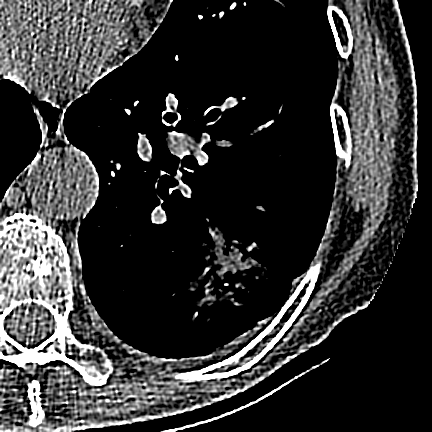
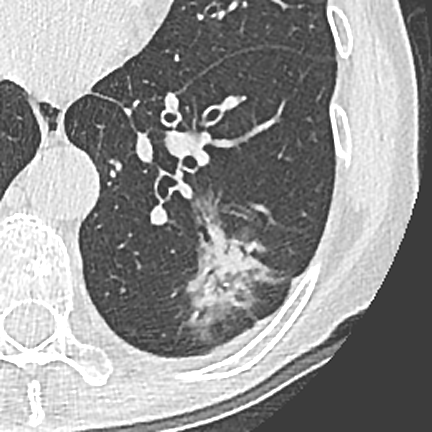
Thoracic CT, several views of one mass.
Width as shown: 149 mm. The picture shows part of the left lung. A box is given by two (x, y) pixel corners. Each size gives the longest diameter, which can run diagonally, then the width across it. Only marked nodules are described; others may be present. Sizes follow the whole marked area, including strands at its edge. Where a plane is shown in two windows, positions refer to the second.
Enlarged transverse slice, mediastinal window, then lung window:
A lobulated or irregular part-solid mass is seen in the left lung, peripheral; it measures about 43 x 29 mm on this slice. The solid part measures about 30 mm. On the soft-tissue window only the solid part remains visible. It lies about 3 mm from the chest wall pleura. Its bounding box is (187, 217)-(272, 342).
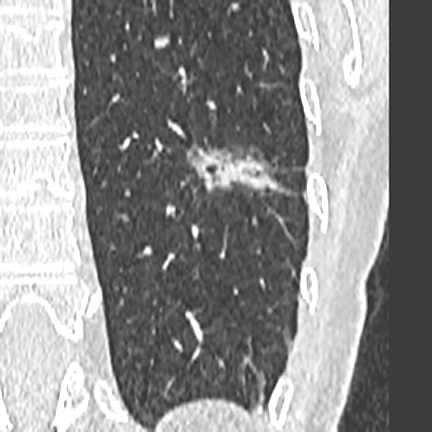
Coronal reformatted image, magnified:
It measures about 32 x 15 mm on this plane. It lies within (190, 152)-(278, 191).
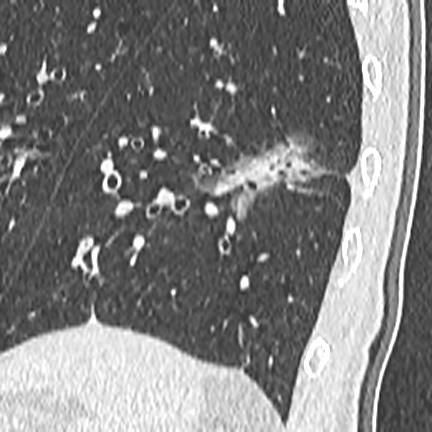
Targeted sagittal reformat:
At this level it is about 40 x 17 mm. Its bounding box is (208, 138)-(322, 188).
Conclusion: Part-solid mass in the left lung. It is 43 x 29 mm at its widest and spans 24 mm craniocaudally.